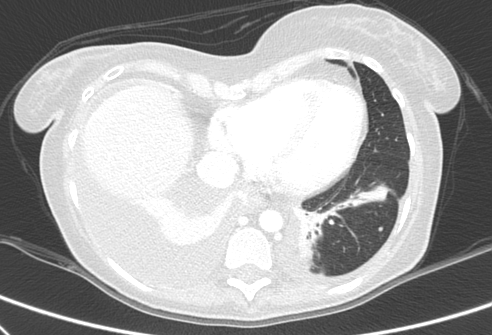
Chest CT with intravenous contrast, an overview slice, then enlarged views.
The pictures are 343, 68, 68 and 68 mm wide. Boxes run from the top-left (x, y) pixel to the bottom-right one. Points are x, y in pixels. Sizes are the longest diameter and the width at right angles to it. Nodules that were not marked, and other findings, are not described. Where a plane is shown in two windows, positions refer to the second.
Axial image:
This slice shows a pulmonary nodule of about 4 mm in the left lower lobe, posteriorly, subpleural. It lies at (381, 229).
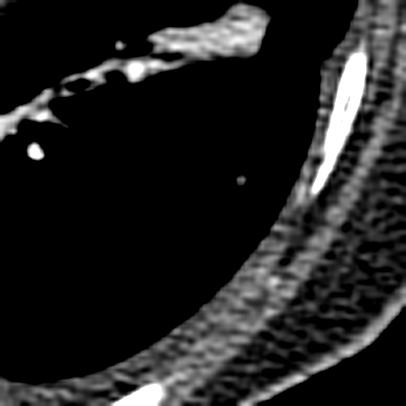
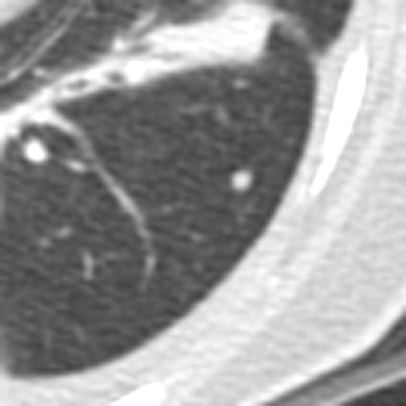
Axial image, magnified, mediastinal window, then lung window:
Pulmonary nodule in the left lower lobe, peripheral, about 4 mm. It lies about 5 mm from the chest wall pleura. Location on the image: (234, 172) to (254, 192).
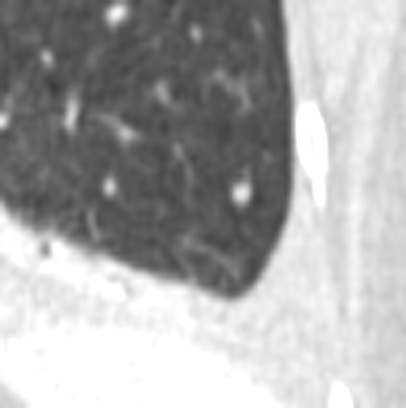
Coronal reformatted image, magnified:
A pulmonary nodule is seen in the left lower lobe; it measures about 5 by 3 mm on this plane. Location on the image: (235, 180) to (251, 209).
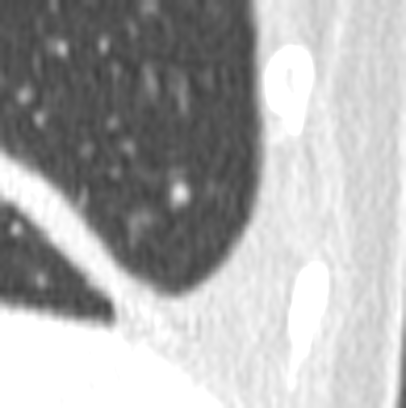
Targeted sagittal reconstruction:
Pulmonary nodule in the left lower lobe, about 5 mm. Position: (172, 180) to (191, 209).
Impression: Pulmonary nodule in the left lower lobe. It has a volume of about 35 mm³ and a craniocaudal extent of 5 mm.